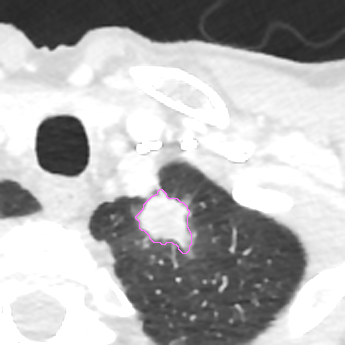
CT of the chest, magnified axial slice, lung window settings.
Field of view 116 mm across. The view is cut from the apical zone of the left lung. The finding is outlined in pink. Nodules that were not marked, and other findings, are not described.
Solid nodule in the left apical zone, abutting the mediastinal or hilar structures, about 22 by 16 mm. It is of uniform soft-tissue density and hides the vessels within it.